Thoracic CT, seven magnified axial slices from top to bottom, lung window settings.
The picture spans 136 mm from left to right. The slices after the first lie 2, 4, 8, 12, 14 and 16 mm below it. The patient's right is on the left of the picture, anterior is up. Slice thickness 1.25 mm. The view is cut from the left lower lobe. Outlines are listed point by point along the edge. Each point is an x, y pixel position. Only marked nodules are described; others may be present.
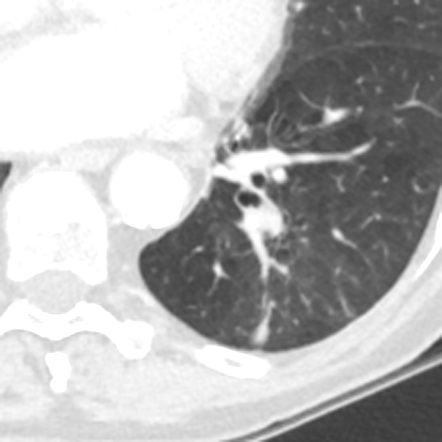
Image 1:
There is a solid nodule in the left lower lobe, measuring about 1.1 x 0.8 cm. Outline: 265,205 258,210 258,226 275,238 287,230 284,214 276,207.
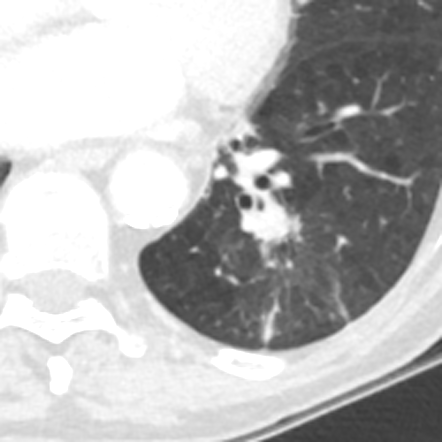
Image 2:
It measures about 1.7 x 1.4 cm on this slice. Outline: 301,216 290,216 281,207 260,215 256,238 264,258 303,233.
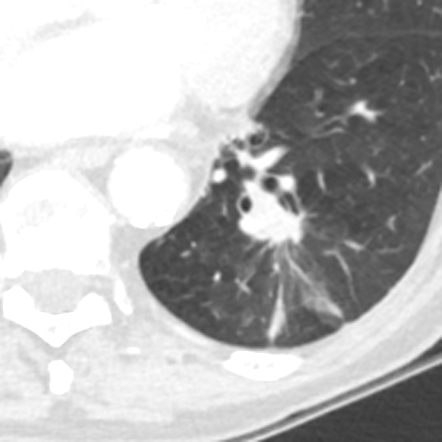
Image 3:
The nodule measures about 2.0 x 1.5 cm here. Its outline runs through 257,191 253,197 256,203 251,215 253,233 277,245 288,239 299,242 303,218 290,216 273,196.
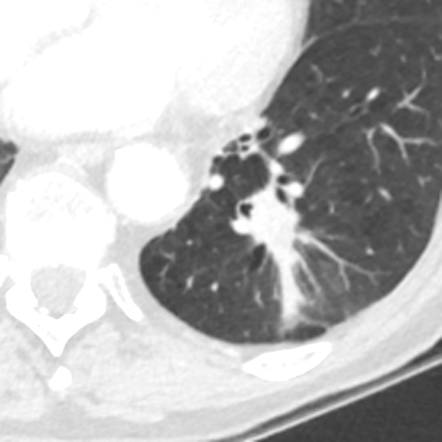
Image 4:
At this level it is about 2.7 x 1.6 cm. It is of uniform soft-tissue density and hides the vessels within it. Its outline runs through 273,184 256,196 249,214 249,229 258,242 269,249 279,268 293,268 300,259 294,245 298,212 280,201.
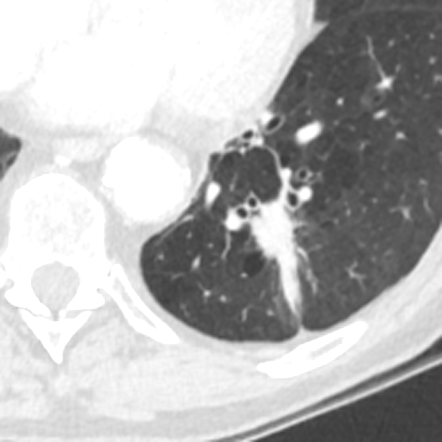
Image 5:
About 1.9 x 1.5 cm here. Its outline runs through 284,198 260,203 261,215 255,216 251,222 260,249 275,259 288,257 296,251 296,224 287,213.
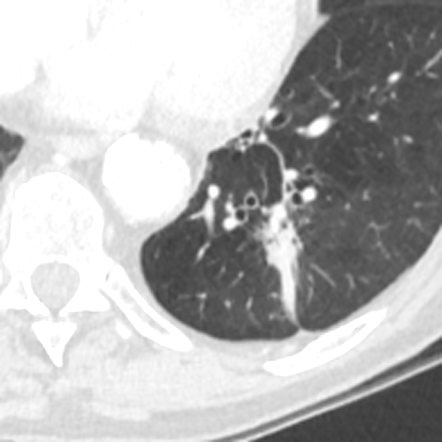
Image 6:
At this level it is about 1.3 x 1.0 cm. Its outline runs through 293,228 279,233 276,242 267,247 271,264 283,267 296,261 298,249 292,240 296,237.
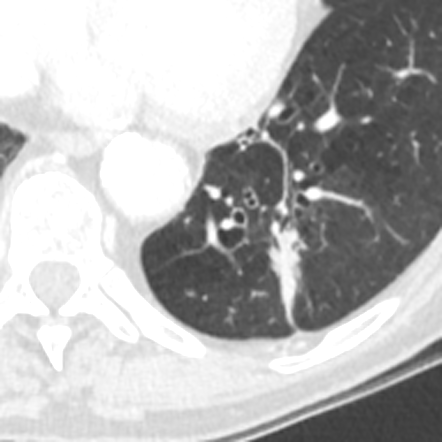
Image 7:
The nodule measures about 1.4 x 1.0 cm here. Its edge follows 295,230 283,233 279,237 278,247 269,250 272,266 282,273 292,272 301,259 294,247 298,242.
Conclusion: Solid nodule in the left lower lobe, up to 2.7 cm on these images.